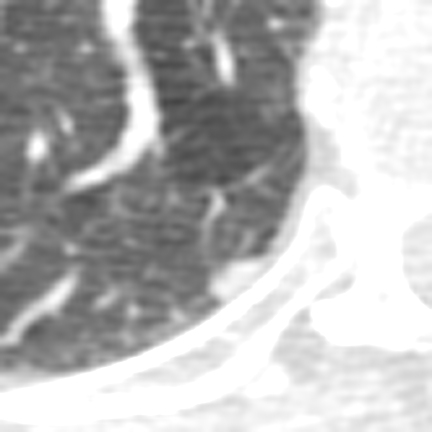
Thoracic CT, targeted axial slice, lung window (level -600, width 1500 HU).
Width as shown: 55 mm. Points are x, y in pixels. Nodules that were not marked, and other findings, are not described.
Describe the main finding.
This slice shows an elongated nodule of about 7 by 3 mm in the lung.
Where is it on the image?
Location on the image: (246, 271).